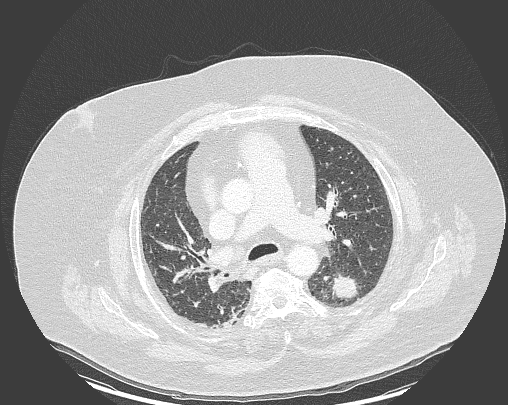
Chest CT with intravenous contrast, axial slice, lung window settings.
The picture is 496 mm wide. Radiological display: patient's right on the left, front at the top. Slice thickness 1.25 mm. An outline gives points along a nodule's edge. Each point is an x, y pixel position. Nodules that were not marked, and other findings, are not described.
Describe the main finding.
This slice shows a solid lung mass of about 28 by 25 mm in the left lung, posterior.
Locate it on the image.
Outline: 335,278 333,292 338,298 346,299 354,297 358,294 355,287 354,279 349,279 343,277 336,277.